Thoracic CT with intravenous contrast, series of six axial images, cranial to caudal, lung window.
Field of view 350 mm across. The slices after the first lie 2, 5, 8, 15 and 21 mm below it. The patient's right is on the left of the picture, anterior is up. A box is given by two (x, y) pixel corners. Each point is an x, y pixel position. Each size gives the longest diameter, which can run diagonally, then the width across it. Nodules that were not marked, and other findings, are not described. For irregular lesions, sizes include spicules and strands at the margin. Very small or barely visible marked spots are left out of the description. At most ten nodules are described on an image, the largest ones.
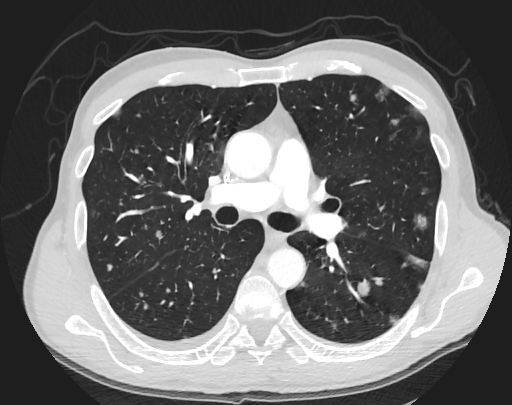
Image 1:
This slice shows many nodules. (1) Nodule, 5 mm, in the mid zone of the right lung, peripheral, within (106, 264)-(112, 271). (2) 5 mm nodule in the right mid lung, posteriorly, at (146, 307). (3) Nodule, 6 mm, in the right mid lung, within (155, 231)-(163, 239). (4) Nodule, 6 mm, in the left mid lung, anterior, within (350, 94)-(357, 101). (5) 13 x 10 mm nodule in the mid zone of the left lung, posterior, away from the chest wall, within (357, 279)-(371, 297). (6) 7 x 5 mm nodule in the left mid zone, posteriorly, surrounded by aerated lung, within (375, 280)-(384, 286). (7) 7 mm nodule in the mid zone of the left lung, posteriorly, within (389, 315)-(398, 322). (8) 7 mm nodule in the left mid zone, anteriorly, within (390, 118)-(400, 126). (9) 18 x 8 mm solid nodule in the left mid zone, within (405, 255)-(429, 273). (10) Nodule, 13 x 10 mm, in the left mid lung, within (413, 213)-(428, 230).
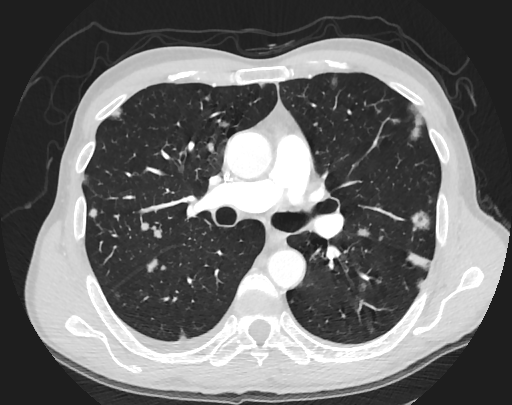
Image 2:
This slice shows many nodules. (1) Nodule, 6 mm, in the mid zone of the right lung, close to the pleura, within (89, 209)-(96, 217). (2) 9 x 5 mm nodule in the mid zone of the right lung, anteriorly, in contact with the chest wall pleura, within (111, 107)-(122, 117). (3) 6 mm nodule in the mid zone of the right lung, surrounded by aerated lung, within (142, 223)-(149, 231). (4) Nodule, 11 x 6 mm, in the right mid lung, surrounded by aerated lung, within (147, 259)-(157, 272). (5) 10 x 7 mm cluster of touching nodules or irregular nodule in the mid zone of the right lung, away from the chest wall, within (152, 226)-(162, 238). (6) Nodule, 7 mm, in the mid zone of the right lung, anteriorly, away from the chest wall, within (207, 143)-(214, 152). (7) Nodule, 8 x 5 mm, in the left mid zone, within (358, 229)-(369, 237). (8) Irregular nodule or cluster of touching nodules, 26 x 11 mm, in the mid zone of the left lung, anteriorly, against the costal pleura, within (410, 104)-(423, 140). (9) Irregular nodule or cluster of touching nodules, 20 x 12 mm, in the left mid lung, within (406, 251)-(430, 271). (10) Nodule, 16 x 15 mm, in the left mid lung, peripheral, within (410, 211)-(429, 231).
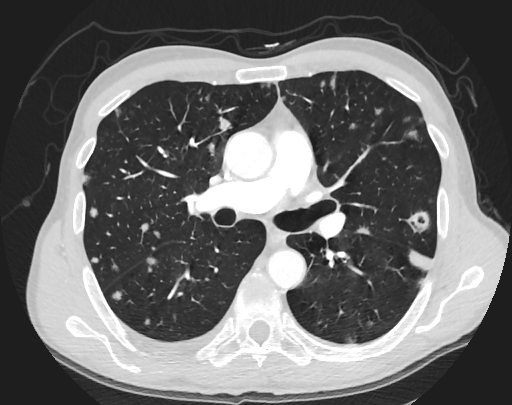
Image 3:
This slice shows many nodules. (1) 10 x 6 mm nodule in the mid zone of the right lung, subpleural, within (91, 205)-(98, 218). (2) 7 mm nodule in the right mid zone, posterior, subpleural, within (113, 291)-(123, 301). (3) Nodule, 6 mm, in the right mid lung, away from the chest wall, within (141, 223)-(149, 232). (4) Nodule, 7 mm, in the right mid zone, away from the chest wall, within (146, 257)-(156, 265). (5) 9 x 6 mm nodule in the right mid lung, anterior, surrounded by aerated lung, within (207, 143)-(215, 155). (6) Nodule, 9 mm, in the right mid lung, anterior, within (220, 118)-(231, 130). (7) Nodule, 11 x 6 mm, in the left mid lung, within (356, 228)-(371, 234). (8) 10 x 8 mm nodule in the left mid zone, anteriorly, within (404, 130)-(418, 140). (9) 19 x 14 mm solid nodule in the mid zone of the left lung, within (408, 249)-(432, 271). (10) Nodule, 17 x 16 mm, in the left mid zone, peripheral, within (408, 211)-(430, 233).
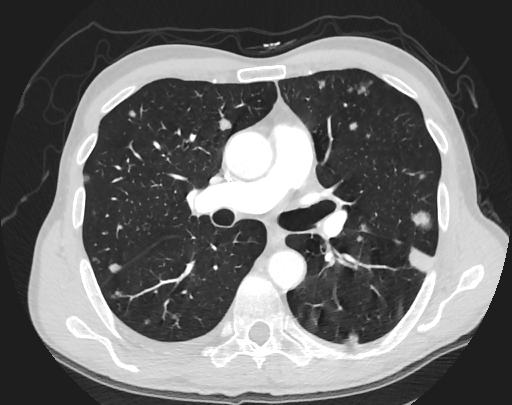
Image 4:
This slice shows many nodules. (1) Nodule, 9 x 6 mm, in the mid zone of the right lung, within (109, 264)-(122, 272). (2) 5 mm nodule in the mid zone of the right lung, anterior, peripheral, within (129, 110)-(135, 117). (3) 10 x 9 mm nodule in the right mid lung, anterior, within (219, 118)-(231, 130). (4) Nodule, 6 mm, in the left mid zone, anterior, peripheral, within (317, 79)-(325, 87). (5) 12 x 9 mm nodule in the mid zone of the left lung, posterior, abutting the pleura, within (344, 334)-(358, 344). (6) Nodule, 7 mm, in the mid zone of the left lung, anteriorly, away from the chest wall, within (350, 121)-(358, 131). (7) Nodule, 6 mm, in the mid zone of the left lung, anterior, within (358, 85)-(366, 94). (8) 6 mm nodule in the left mid zone, within (361, 224)-(368, 232). (9) 21 x 16 mm solid nodule in the mid zone of the left lung, within (409, 246)-(433, 272). (10) Nodule, 17 x 13 mm, in the left mid zone, close to the pleura, within (411, 210)-(432, 229).
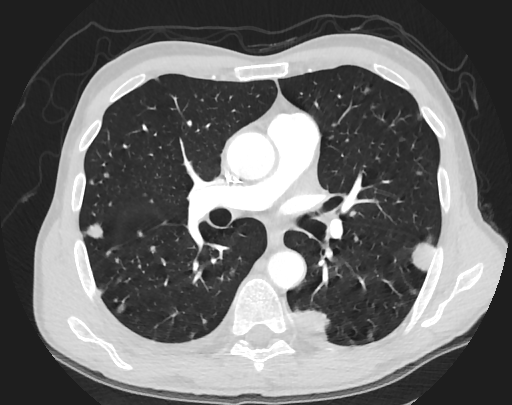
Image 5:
Numerous pulmonary lesions are seen on this slice. (1) Nodule, 13 x 11 mm, in the right mid lung, close to the pleura, within (86, 223)-(104, 238). (2) Nodule, 5 mm, in the mid zone of the right lung, posteriorly, at (101, 292). (3) 8 x 4 mm nodule in the right mid zone, posteriorly, peripheral, within (117, 303)-(125, 313). (4) Nodule, 6 x 3 mm, in the mid zone of the right lung, at (139, 232). (5) Nodule, 5 mm, in the mid zone of the right lung, surrounded by aerated lung, at (153, 249). (6) 5 mm nodule in the mid zone of the right lung, anteriorly, surrounded by aerated lung, at (190, 123). (7) 32 x 18 mm solid mass in the left mid lung, posterior, within (292, 308)-(330, 339). (8) 5 mm nodule in the mid zone of the left lung, surrounded by aerated lung, within (349, 211)-(356, 217). (9) 5 mm nodule in the left mid lung, posteriorly, against the costal pleura, within (410, 289)-(416, 295). (10) Solid nodule, 20 x 17 mm, in the left mid zone, against the costal pleura, within (412, 242)-(435, 271).
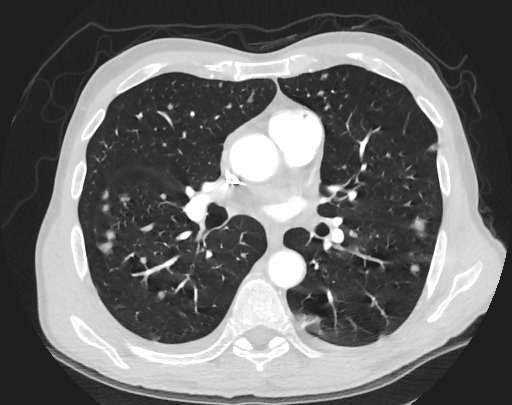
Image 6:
Numerous pulmonary nodules are seen on this slice. (1) Nodule, 8 x 5 mm, in the right mid lung, within (101, 189)-(108, 200). (2) Nodule, 6 mm, in the mid zone of the right lung, surrounded by aerated lung, within (103, 204)-(109, 212). (3) Irregular nodule or cluster of touching nodules, 17 x 11 mm, in the mid zone of the right lung, peripheral, within (99, 232)-(115, 255). (4) 7 mm cluster of touching nodules or irregular nodule in the right mid zone, within (120, 197)-(129, 206). (5) Nodule, 6 mm, in the mid zone of the right lung, posterior, within (158, 292)-(164, 299). (6) Irregular nodule or cluster of touching nodules, 9 x 4 mm, anteriorly, within (247, 91)-(254, 102). (7) 7 x 4 mm nodule in the left mid zone, within (350, 229)-(357, 237). (8) Solid nodule, 7 mm, in the left mid zone, within (411, 262)-(419, 272). (9) Solid nodule, 15 x 9 mm, in the left mid zone, within (414, 217)-(425, 237). (10) 8 x 6 mm nodule in the left mid zone, in contact with the chest wall pleura, within (427, 143)-(437, 151).
Summary: These slices show multiple lesions in both lungs.